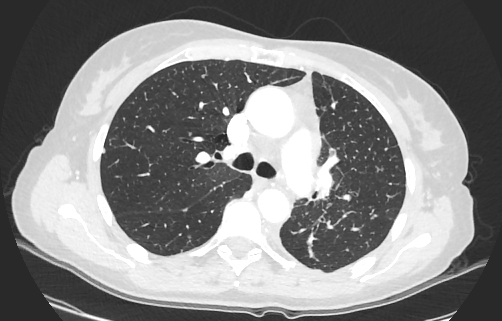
CT of the chest, transverse slice, lung window (level -550, width 1400 HU).
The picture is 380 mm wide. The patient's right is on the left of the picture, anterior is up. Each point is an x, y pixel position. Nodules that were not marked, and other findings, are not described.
{"findings": "There are three pulmonary nodules on this slice. (1) Nodule, 0.4 x 0.3 cm, in the right lung, in contact with the chest wall pleura, at (104, 151). (2) Nodule, 0.4 x 0.2 cm, in the right lung, posteriorly, surrounded by aerated lung, at (161, 207). (3) 0.4 x 0.3 cm nodule in the mid zone of the right lung, posterior, at (190, 237).", "impression": "Multiple pulmonary nodules in the right lung, up to 0.4 cm here."}